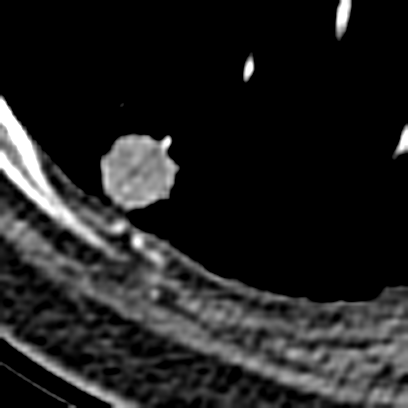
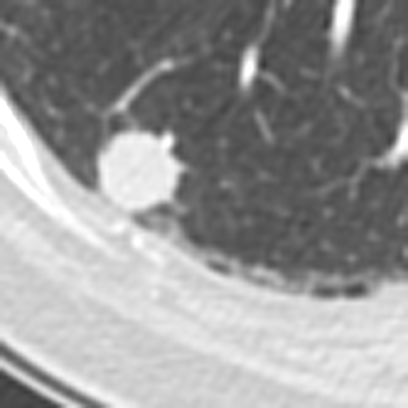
Thoracic CT, one lung nodule in several planes.
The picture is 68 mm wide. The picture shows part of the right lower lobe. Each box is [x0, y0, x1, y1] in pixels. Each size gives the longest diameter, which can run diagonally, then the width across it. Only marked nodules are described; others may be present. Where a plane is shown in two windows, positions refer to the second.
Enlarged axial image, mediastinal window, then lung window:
There is a solid lung nodule in the right lower lobe, measuring about 13 x 12 mm. It is of soft-tissue attenuation, about 60 HU. Its bounding box is [103, 143, 181, 210].
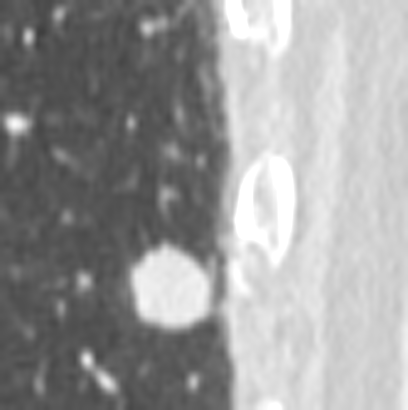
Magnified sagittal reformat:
Solid lung nodule in the right lower lobe, about 13 x 12 mm. It lies within [139, 253, 210, 325].
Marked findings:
Solid lung nodule in the right lower lobe. It is 13 x 12 mm at its widest and spans 12 mm craniocaudally.